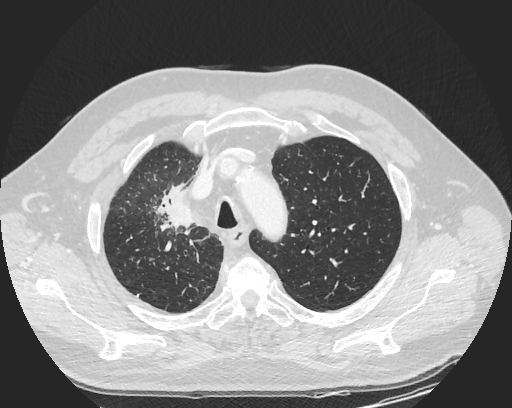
CT of the chest, series of four axial images, cranial to caudal, lung window.
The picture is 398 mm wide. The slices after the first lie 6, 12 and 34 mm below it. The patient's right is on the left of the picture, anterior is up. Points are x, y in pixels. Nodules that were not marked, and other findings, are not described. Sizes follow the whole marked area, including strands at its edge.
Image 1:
There is a solid mass in the right upper lobe, anteriorly, measuring about 36 by 30 mm. It is larger on the slices above. Position: (175, 205).
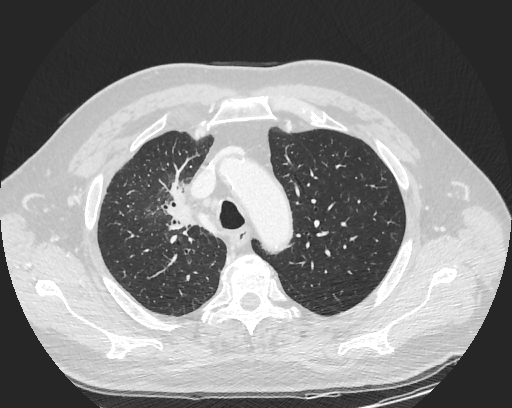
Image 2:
The mass measures about 35 by 19 mm here. It is larger on the slices above. Position: (180, 212).
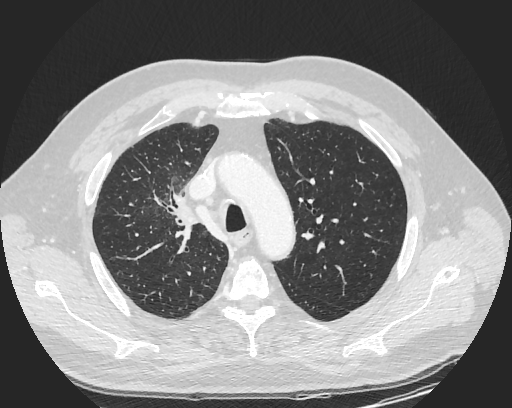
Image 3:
It measures about 29 by 16 mm on this slice. It is larger on the slices above. Location on the image: (183, 213).
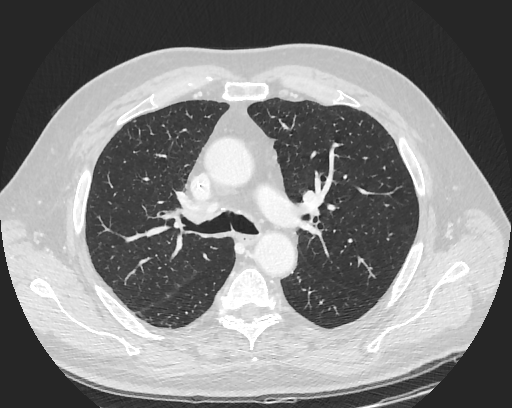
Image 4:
No marked nodule on this slice.
Summary: Mass in the right upper lobe, up to 36 mm on these images.